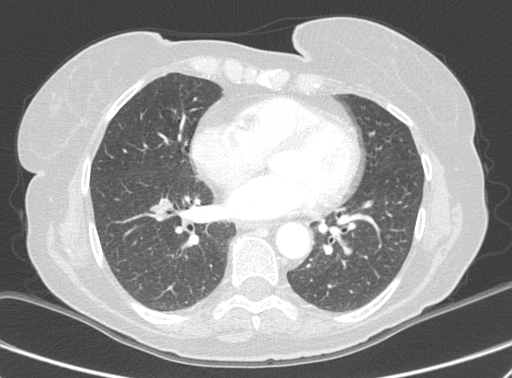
CT of the chest, six axial slices from top to bottom, lung window (level -600, width 1600 HU).
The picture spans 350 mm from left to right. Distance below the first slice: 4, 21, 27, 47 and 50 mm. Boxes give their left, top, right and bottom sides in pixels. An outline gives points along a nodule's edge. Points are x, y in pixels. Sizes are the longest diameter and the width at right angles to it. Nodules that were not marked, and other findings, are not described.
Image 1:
Solid pulmonary nodule in the left lung, posterior, about 5 mm. It is larger on the slices below. Position: left=345, top=249, right=352, bottom=256.
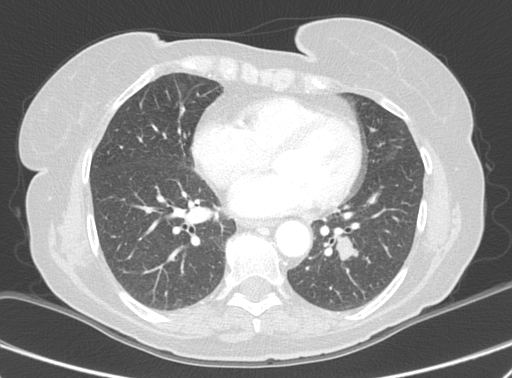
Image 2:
Solid pulmonary nodule in the left lung, posterior, away from the chest wall, about 18 x 15 mm. It is of uniform soft-tissue density and hides the vessels within it. Its outline runs through (338, 238) (338, 244) (336, 249) (340, 259) (344, 260) (353, 255) (358, 255) (357, 251) (353, 248) (352, 244) (347, 237).
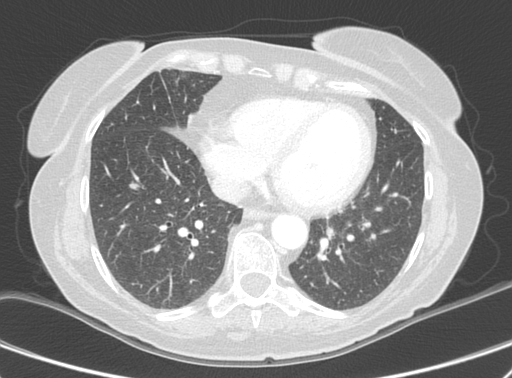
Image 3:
An oval pulmonary nodule is seen in the lower zone of the left lung; it measures about 9 x 5 mm on this slice. Location on the image: left=327, top=227, right=333, bottom=239.
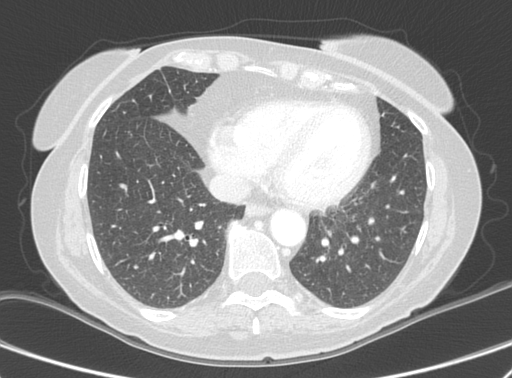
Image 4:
This slice shows a pulmonary nodule of about 4 mm in the left lower lung. Position: (330, 232).
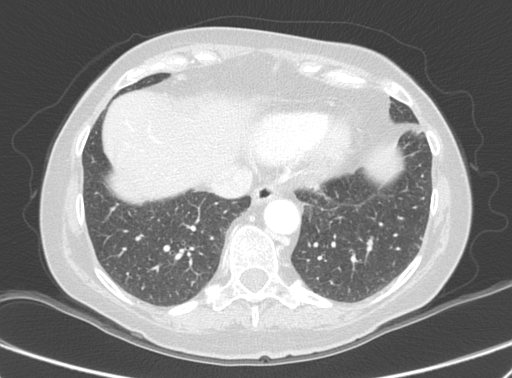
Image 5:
This slice shows a pulmonary nodule of about 5 mm in the lower zone of the left lung, surrounded by aerated lung. Its bounding box is left=367, top=240, right=373, bottom=246.
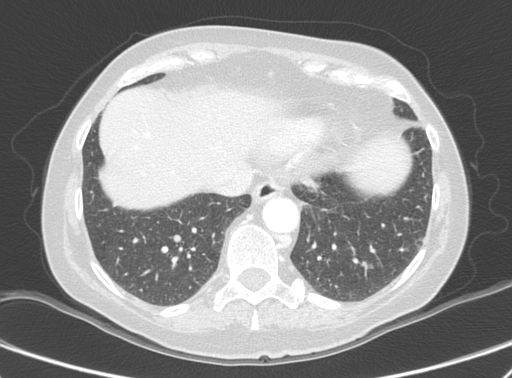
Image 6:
A pulmonary nodule is seen in the right lower lung, surrounded by aerated lung; it measures about 6 mm on this slice. Location on the image: left=174, top=235, right=181, bottom=242.
Impression: Multiple pulmonary nodules in both lungs.